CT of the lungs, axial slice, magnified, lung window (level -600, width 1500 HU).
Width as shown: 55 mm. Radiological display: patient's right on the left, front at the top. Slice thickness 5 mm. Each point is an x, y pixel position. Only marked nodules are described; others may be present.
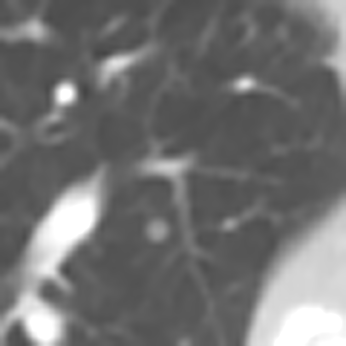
On this image: A nodule is seen in the lung, away from the chest wall; it measures about 4 mm on this slice. Position: (159, 232).